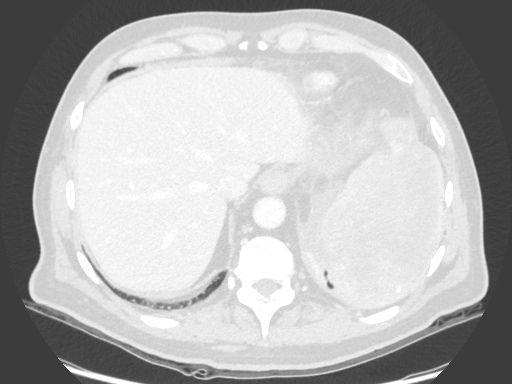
Chest CT with intravenous contrast, an overview slice, then enlarged views.
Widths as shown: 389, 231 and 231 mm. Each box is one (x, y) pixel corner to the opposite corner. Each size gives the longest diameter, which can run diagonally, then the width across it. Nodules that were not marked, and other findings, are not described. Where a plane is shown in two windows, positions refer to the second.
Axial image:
Solid mass in the left lung, against the costal pleura, about 14.2 x 10.4 cm. It lies within (305, 130) to (444, 304).
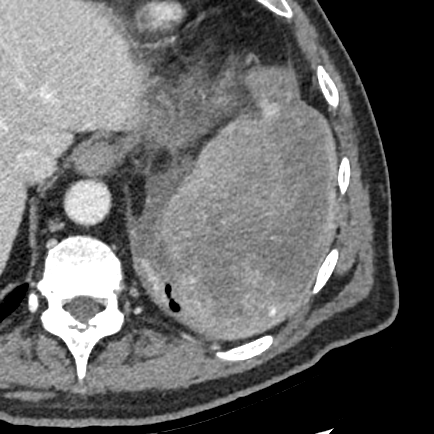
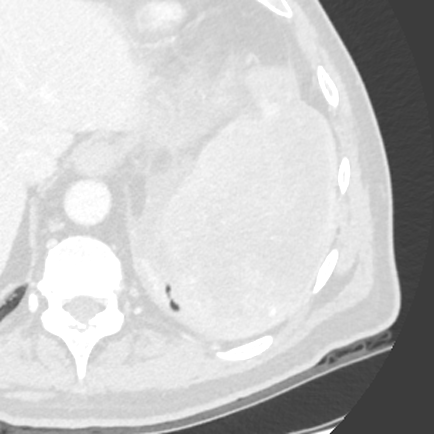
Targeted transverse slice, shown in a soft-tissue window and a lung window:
A solid mass is seen in the left lung, against the costal pleura; it measures about 14.2 x 10.4 cm on this slice. It is of soft-tissue attenuation, about 60 HU. Position: (138, 84) to (337, 333).
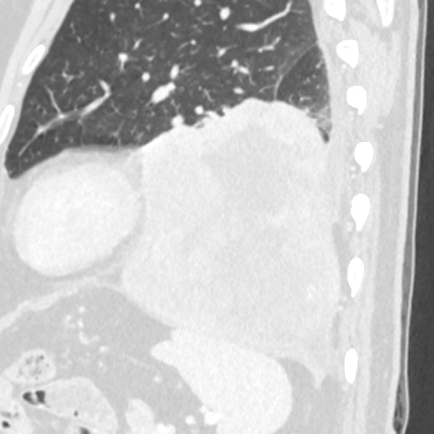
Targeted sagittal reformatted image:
There is a solid mass in the left lung, measuring about 13.8 x 13.5 cm. Its bounding box is (120, 100) to (349, 348).
Impression: Solid mass in the left lung. It is 14.2 x 10.4 cm at its widest and spans 142 mm craniocaudally.